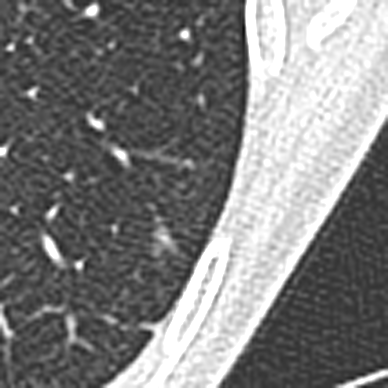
Chest CT, targeted axial image, lung window settings.
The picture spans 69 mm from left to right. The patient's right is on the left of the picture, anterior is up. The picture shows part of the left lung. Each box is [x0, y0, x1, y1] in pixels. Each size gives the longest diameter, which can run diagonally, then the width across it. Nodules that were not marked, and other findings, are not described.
- Findings: This slice shows an irregular nodule or cluster of touching nodules of about 0.6 x 0.6 cm in the left lung, close to the pleura.
- Position: It lies within [152, 228, 180, 260].